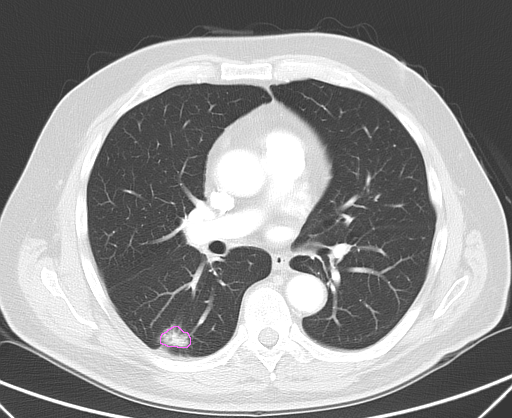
Chest CT with intravenous contrast, transverse slice, lung window.
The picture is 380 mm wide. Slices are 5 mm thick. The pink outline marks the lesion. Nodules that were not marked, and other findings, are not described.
Findings: There is a nodule in the right mid zone, posteriorly, measuring about 2.2 x 1.5 cm.
Conclusion: 2.2 cm nodule in the right mid zone.